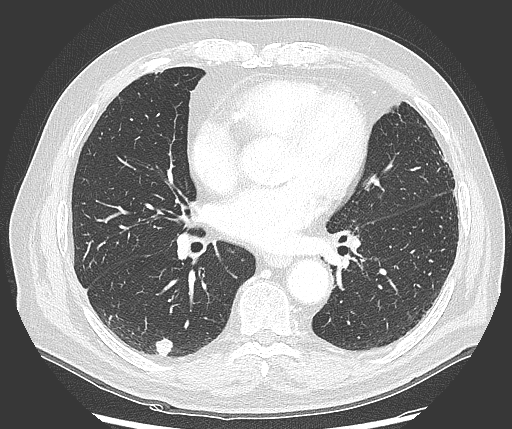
Chest CT, five axial slices from top to bottom, lung window (level -600, width 1500 HU).
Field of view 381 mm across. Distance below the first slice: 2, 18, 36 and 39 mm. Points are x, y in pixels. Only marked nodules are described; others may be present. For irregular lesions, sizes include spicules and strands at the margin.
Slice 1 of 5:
A solid nodule is seen in the right mid zone, posterior, in contact with the chest wall pleura; it measures about 14 by 13 mm on this slice. It is dense throughout, with no ground-glass part. Location on the image: (164, 347).
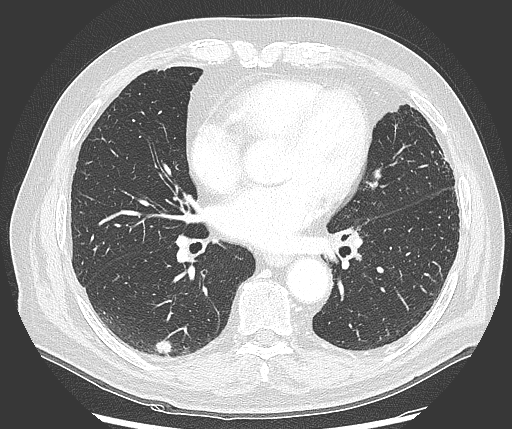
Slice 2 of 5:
Two nodules are seen on this slice. (1) 12 by 11 mm solid nodule in the mid zone of the right lung, posterior, at (165, 347). (2) Solid mass, 20 by 11 mm, in the left lung, at (350, 242).
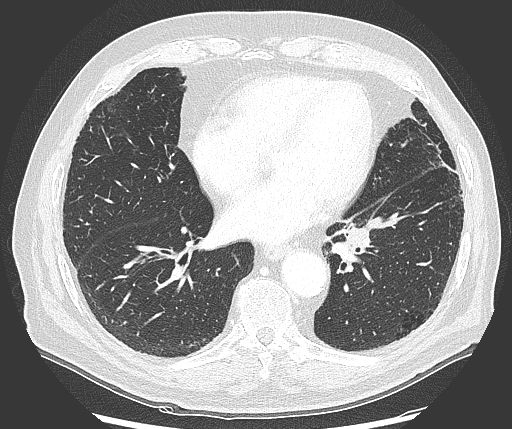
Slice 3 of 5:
Solid mass in the left lung, about 20 by 13 mm. Position: (362, 236).
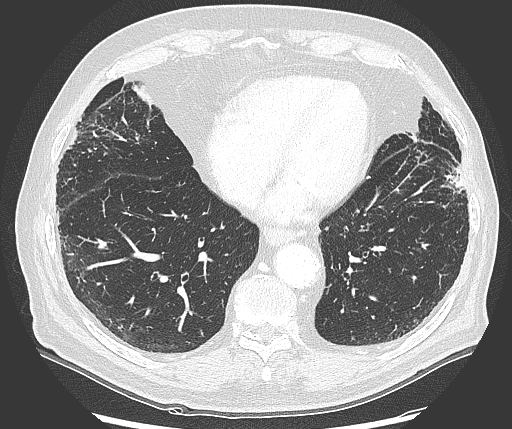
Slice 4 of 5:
Solid nodule in the left lower lung, about 18 by 10 mm. It lies at (457, 181).
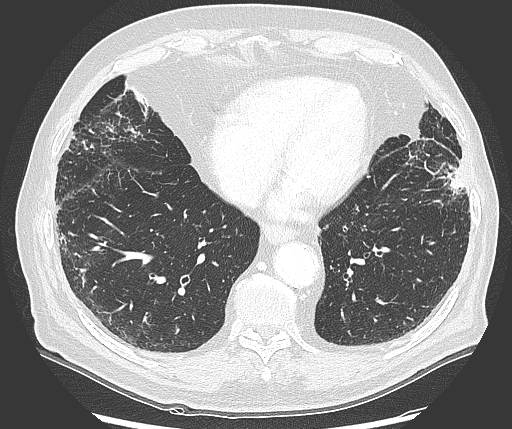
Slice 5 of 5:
There is a solid nodule in the left lower zone, measuring about 25 by 13 mm. It lies at (460, 183).
Summary: Multiple pulmonary nodules in both lungs.